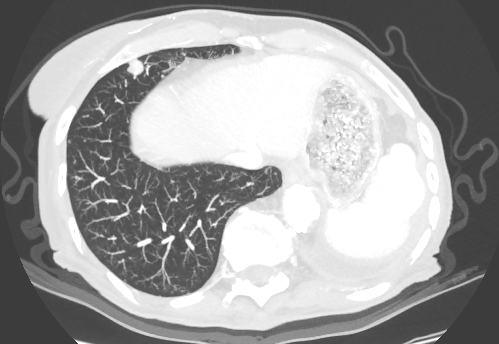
CT of the lungs with intravenous contrast, 9 mm axial MIP, lung window settings.
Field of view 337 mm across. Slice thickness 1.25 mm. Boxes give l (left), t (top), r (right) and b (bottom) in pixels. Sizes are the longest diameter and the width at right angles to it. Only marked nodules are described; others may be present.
- Findings: This projection shows a solid pulmonary nodule of about 1.1 x 1.1 cm in the right lung, anteriorly.
- Position: Its bounding box is l=128, t=60, r=143, b=76.
- Impression: Right lung: solid pulmonary nodule, 1.1 cm.